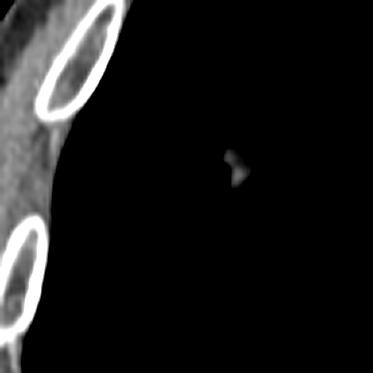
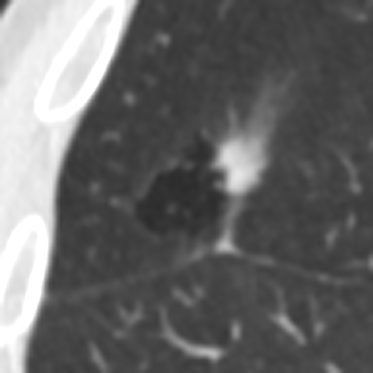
CT of the lungs, enlarged transverse slice, mediastinal window, then lung window.
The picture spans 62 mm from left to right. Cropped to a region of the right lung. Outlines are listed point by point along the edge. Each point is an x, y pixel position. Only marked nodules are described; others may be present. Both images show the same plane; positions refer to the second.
Findings: A rounded solid pulmonary nodule is seen in the right lung, surrounded by aerated lung; it measures about 10 by 9 mm on this slice. Outline: (254, 140) (231, 144) (218, 157) (231, 197) (254, 197) (263, 184) (267, 150).
Conclusion: Right lung: solid pulmonary nodule, 10 mm.